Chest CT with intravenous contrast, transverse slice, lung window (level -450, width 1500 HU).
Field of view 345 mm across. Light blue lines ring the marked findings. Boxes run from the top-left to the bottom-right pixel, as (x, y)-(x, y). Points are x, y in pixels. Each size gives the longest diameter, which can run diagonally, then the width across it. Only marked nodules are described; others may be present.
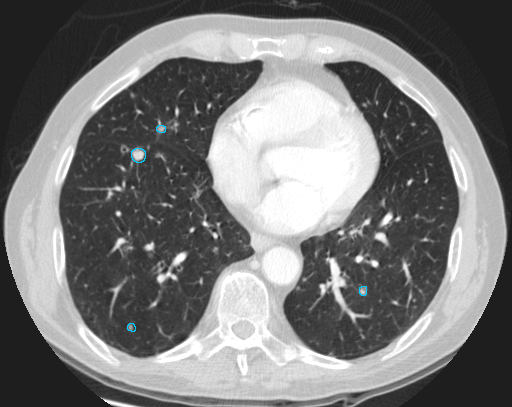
There are four pulmonary nodules on this slice. (1) 5 mm nodule in the right lower lung, posteriorly, within (128, 324)-(134, 330). (2) Solid nodule, 9 mm, in the right lower zone, surrounded by aerated lung, within (132, 149)-(144, 161). (3) 5 mm nodule in the lower zone of the right lung, anterior, within (157, 126)-(164, 131). (4) Nodule, 5 mm, in the lower zone of the left lung, posteriorly, at (362, 290).